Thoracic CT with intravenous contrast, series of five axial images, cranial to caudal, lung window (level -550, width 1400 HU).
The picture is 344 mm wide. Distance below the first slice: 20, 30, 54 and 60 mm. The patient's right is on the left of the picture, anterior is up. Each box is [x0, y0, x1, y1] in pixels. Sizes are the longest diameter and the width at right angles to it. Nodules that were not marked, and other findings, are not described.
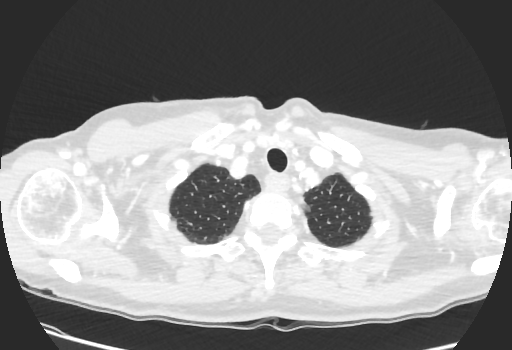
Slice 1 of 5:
No nodule is marked on this slice.
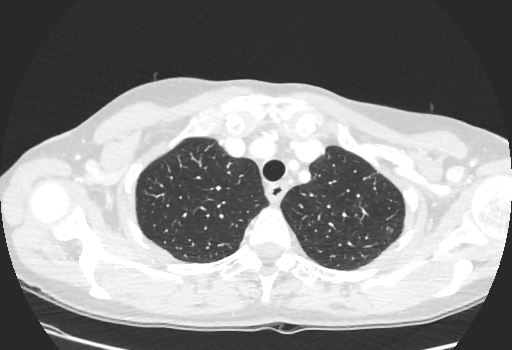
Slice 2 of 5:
No nodule is marked on this slice.
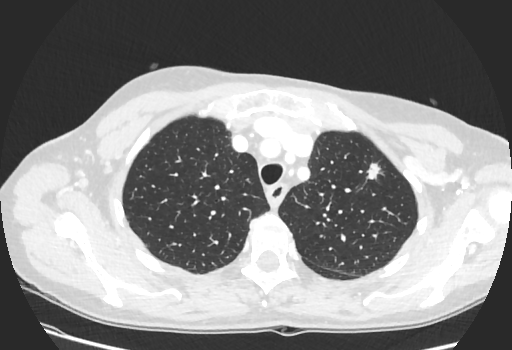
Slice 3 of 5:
This slice shows a lobulated or irregular solid nodule of about 1.1 x 0.6 cm in the left upper lobe, anteriorly, peripheral. It is of uniform soft-tissue density and hides the vessels within it. Its bounding box is [368, 164, 379, 178].
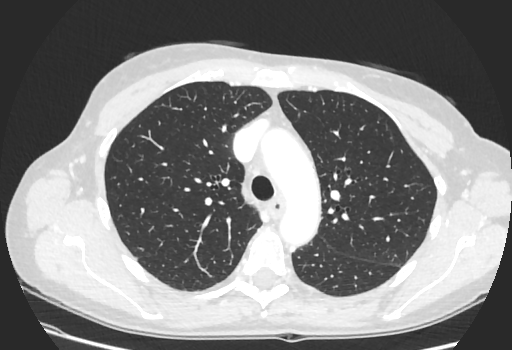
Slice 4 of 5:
No nodule is recorded at this level.
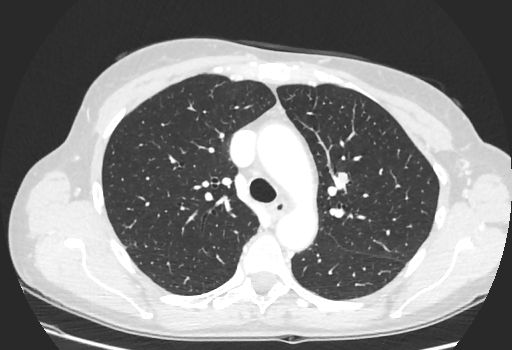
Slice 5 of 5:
No nodule is recorded at this level.
Summary: Solid nodule in the left upper lobe, up to 1.1 cm on these images.